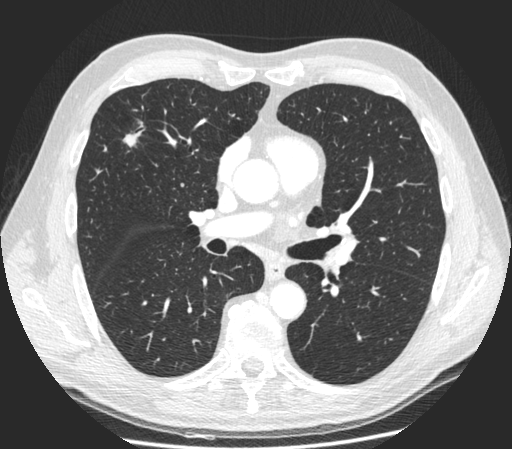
CT of the lungs, whole-chest slice followed by magnified views.
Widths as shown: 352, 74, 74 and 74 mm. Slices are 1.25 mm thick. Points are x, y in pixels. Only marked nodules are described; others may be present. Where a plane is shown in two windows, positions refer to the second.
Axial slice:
A solid pulmonary nodule is seen in the mid zone of the right lung, anterior, away from the chest wall; it measures about 14 by 10 mm on this slice. Location on the image: (130, 140).
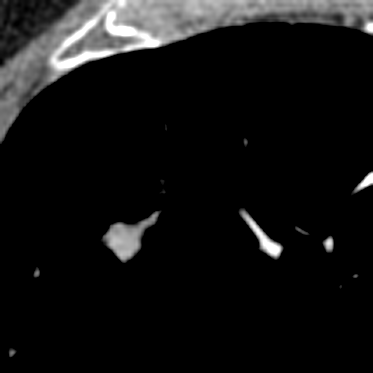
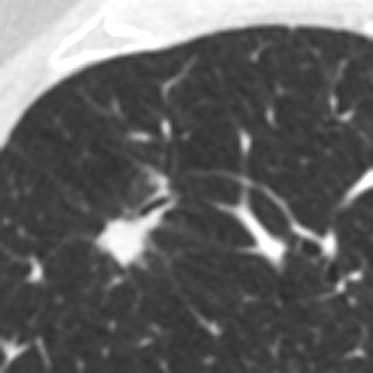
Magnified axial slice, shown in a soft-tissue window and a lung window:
At this level it is about 14 by 10 mm.
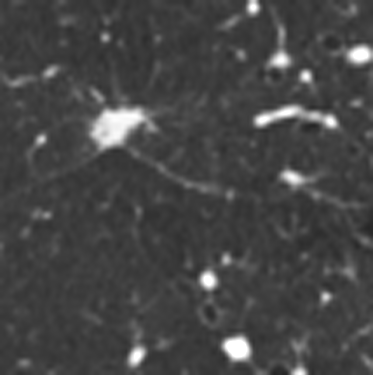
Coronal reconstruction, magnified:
It measures about 10 by 8 mm on this plane.
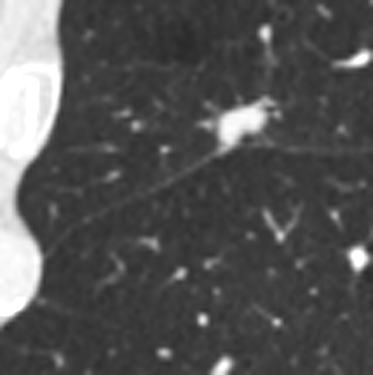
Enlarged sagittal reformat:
At this level it is about 12 by 8 mm.
Conclusion: Solid pulmonary nodule in the mid zone of the right lung. It is 14 by 10 mm at its widest and spans 9 mm craniocaudally.